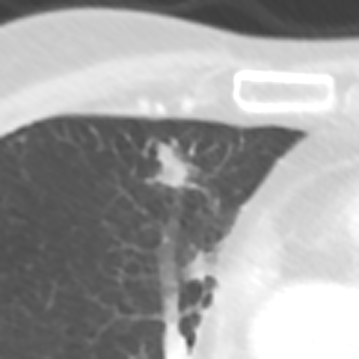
Chest CT, axial slice, magnified, lung window settings.
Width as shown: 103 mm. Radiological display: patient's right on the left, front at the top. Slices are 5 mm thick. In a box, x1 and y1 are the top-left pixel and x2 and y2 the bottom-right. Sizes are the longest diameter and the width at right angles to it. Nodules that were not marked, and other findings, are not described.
FINDINGS: Solid nodule in the lung, about 15 x 10 mm. It lies within x1=157 y1=143 x2=192 y2=189.